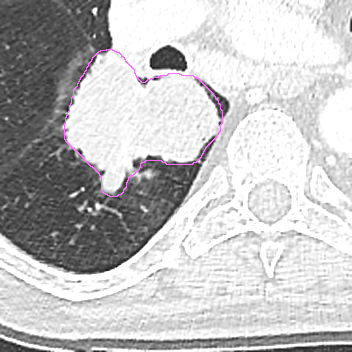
Chest CT, transverse slice, magnified, lung window settings.
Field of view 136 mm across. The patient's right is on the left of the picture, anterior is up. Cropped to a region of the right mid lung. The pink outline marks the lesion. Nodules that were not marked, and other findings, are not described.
Description: A solid mass is seen in the right mid zone, against the mediastinum or hilum; it measures about 60 x 55 mm on this slice.